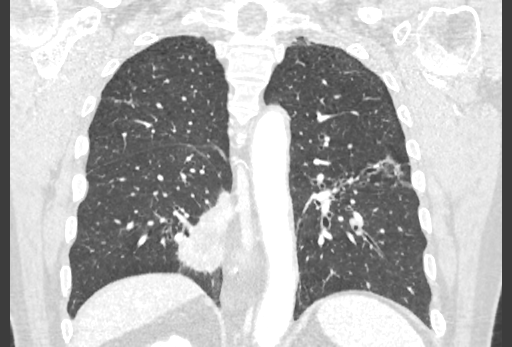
CT of the lungs, coronal reformatted image, lung window (level -600, width 1600 HU).
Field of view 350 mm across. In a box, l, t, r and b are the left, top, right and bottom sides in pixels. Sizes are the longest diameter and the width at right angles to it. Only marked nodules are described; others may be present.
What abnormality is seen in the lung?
This plane shows a solid mass of about 58 x 32 mm in the right lower lobe.
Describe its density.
It is dense throughout, with no ground-glass part.
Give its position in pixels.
Its bounding box is l=179, t=192, r=235, b=271.